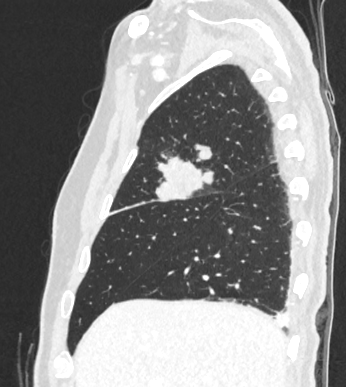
Thoracic CT, contrast-enhanced, sagittal reformatted image, lung window.
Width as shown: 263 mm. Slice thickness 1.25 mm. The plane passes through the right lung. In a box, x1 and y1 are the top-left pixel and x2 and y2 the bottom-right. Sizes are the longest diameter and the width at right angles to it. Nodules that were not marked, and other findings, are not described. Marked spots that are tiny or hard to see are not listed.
On this image: Solid nodule in the right lung, about 12 x 10 mm. It is of uniform soft-tissue density and hides the vessels within it. It lies within x1=197 y1=146 x2=210 y2=158.